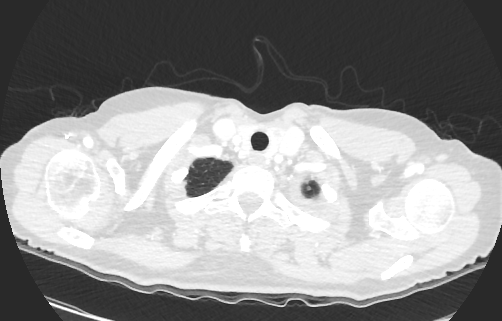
CT of the chest, contrast-enhanced, six axial slices from top to bottom, lung window settings.
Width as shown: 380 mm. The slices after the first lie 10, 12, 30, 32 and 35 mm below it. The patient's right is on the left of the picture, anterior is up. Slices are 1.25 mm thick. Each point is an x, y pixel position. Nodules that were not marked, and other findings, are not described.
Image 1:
This slice shows a lung nodule of about 4 mm in the left upper lung, in contact with the chest wall pleura. It lies at (309, 188).
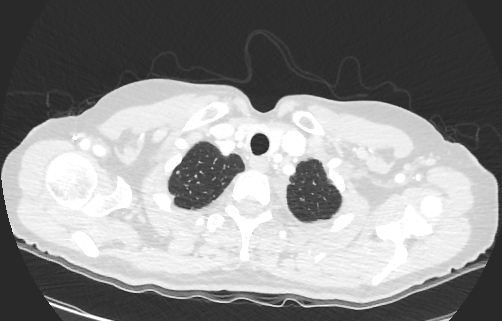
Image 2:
A lung nodule is seen in the right upper lung, peripheral; it measures about 4 mm on this slice. Distance to the pleura is about 2 mm. Position: (178, 172).
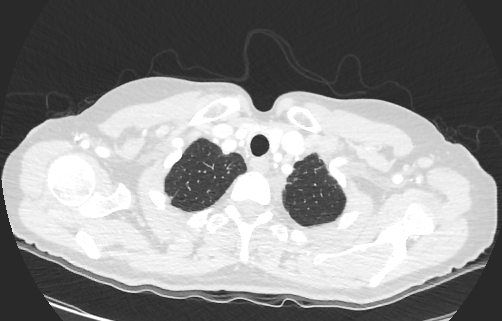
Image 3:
There are two pulmonary nodules on this slice. (1) Lung nodule, 3 mm, in the right upper zone, surrounded by aerated lung, at (205, 172). (2) Lung nodule, 4 mm, in the upper zone of the left lung, at (294, 180).
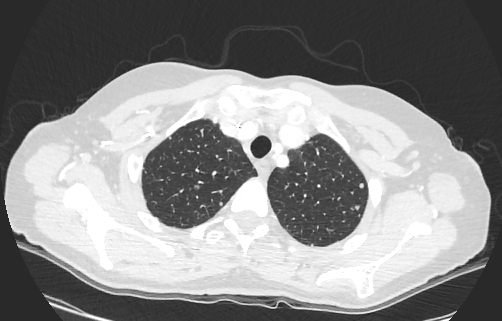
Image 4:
Five nodules are seen on this slice. (1) 4 mm lung nodule in the right upper lung, anterior, abutting the pleura, at (170, 138). (2) Lung nodule, 5 mm, in the upper zone of the right lung, at (196, 187). (3) Lung nodule, 5 mm, in the upper zone of the right lung, posteriorly, abutting the mediastinal or hilar structures, at (221, 204). (4) Lung nodule, 5 mm, in the upper zone of the left lung, peripheral, at (357, 208). (5) 5 mm lung nodule in the left upper zone, at (361, 184).
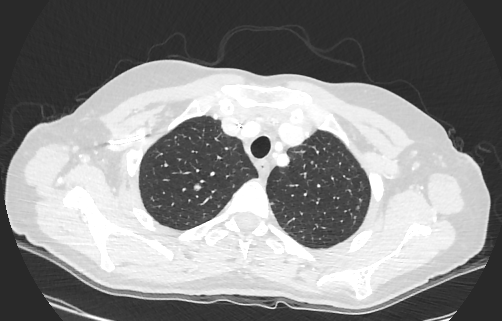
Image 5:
This slice shows four pulmonary nodules. (1) Lung nodule, 4 mm, in the upper zone of the right lung, surrounded by aerated lung, at (166, 165). (2) 6 mm lung nodule in the right upper zone, away from the chest wall, at (197, 188). (3) 4 mm lung nodule in the left upper zone, at (272, 203). (4) 3 mm lung nodule in the left upper zone, at (357, 207).
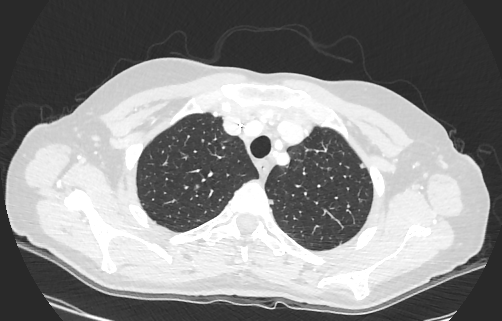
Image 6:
Three nodules are seen on this slice. (1) 4 mm lung nodule in the upper zone of the right lung, at (197, 186). (2) Lung nodule, 5 mm, in the upper zone of the left lung, against the mediastinum or hilum, at (271, 202). (3) Lung nodule, 5 mm, in the left upper zone, against the costal pleura, at (362, 166).
IMPRESSION: Multiple pulmonary nodules in both lungs.